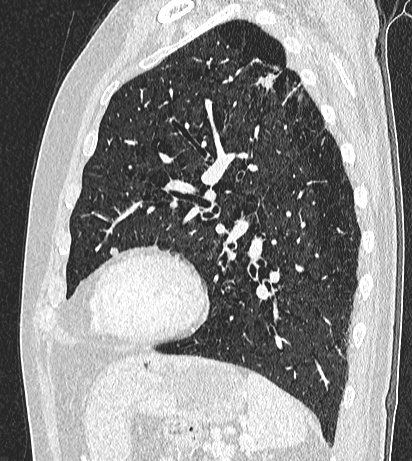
CT of the chest, sagittal reformatted image, lung window (level -500, width 1500 HU).
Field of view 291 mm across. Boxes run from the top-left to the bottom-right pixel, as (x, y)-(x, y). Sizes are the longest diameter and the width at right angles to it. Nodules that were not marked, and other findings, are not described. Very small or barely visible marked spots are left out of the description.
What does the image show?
This plane shows a solid nodule of about 6 mm in the mid lung, anteriorly.
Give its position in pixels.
Position: (111, 247)-(118, 254).